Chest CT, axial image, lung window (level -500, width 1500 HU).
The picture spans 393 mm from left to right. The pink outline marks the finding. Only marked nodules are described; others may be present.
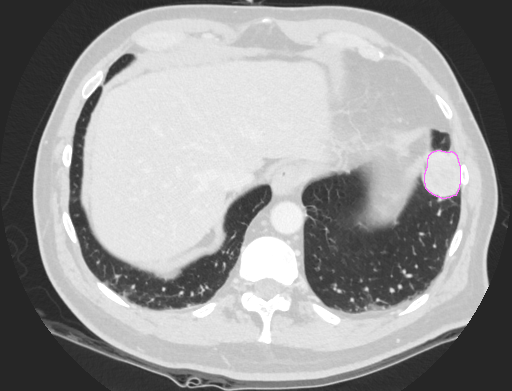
FINDINGS: A solid lung mass is seen in the lower zone of the left lung, anteriorly; it measures about 3.6 x 3.2 cm on this slice. It is of uniform soft-tissue density and hides the vessels within it.
Impression: Lower zone of the left lung: solid lung mass, 3.6 cm.